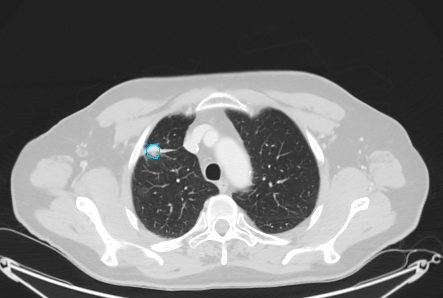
Chest CT, axial image through the upper lungs, lung window (level -450, width 1500 HU).
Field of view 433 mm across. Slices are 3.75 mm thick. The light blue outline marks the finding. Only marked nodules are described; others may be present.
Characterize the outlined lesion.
This slice shows a solid nodule of about 13 x 12 mm in the right upper lobe.